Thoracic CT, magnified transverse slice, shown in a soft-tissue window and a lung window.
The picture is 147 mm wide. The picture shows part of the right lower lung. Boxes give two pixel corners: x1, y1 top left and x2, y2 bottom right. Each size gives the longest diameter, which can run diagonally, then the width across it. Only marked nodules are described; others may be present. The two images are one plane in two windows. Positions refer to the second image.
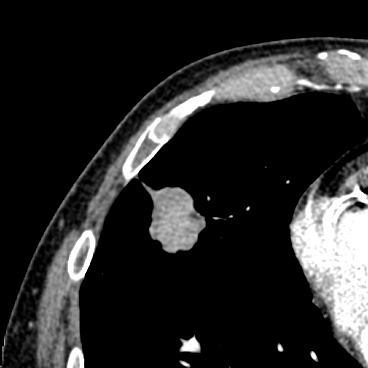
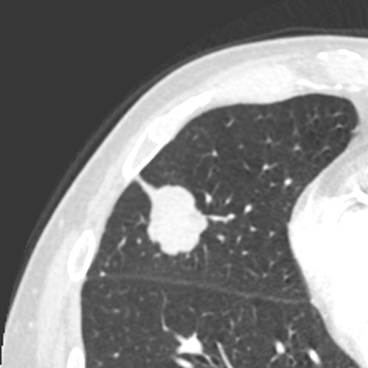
On this image: This slice shows a solid lung mass of about 33 x 23 mm in the lower zone of the right lung, close to the pleura. It is of uniform soft-tissue density and hides the vessels within it. On the soft-tissue window it remains visible, about 90 HU. Its bounding box is x1=142 y1=182 x2=205 y2=252.
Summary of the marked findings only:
33 mm solid lung mass in the lower zone of the right lung.